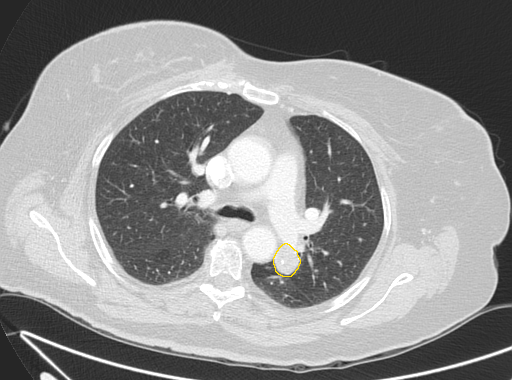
CT of the chest, transverse slice, lung window (level -500, width 1500 HU).
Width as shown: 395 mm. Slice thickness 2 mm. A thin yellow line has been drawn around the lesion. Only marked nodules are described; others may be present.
There is a solid pulmonary nodule in the left lung, posterior, measuring about 25 x 20 mm.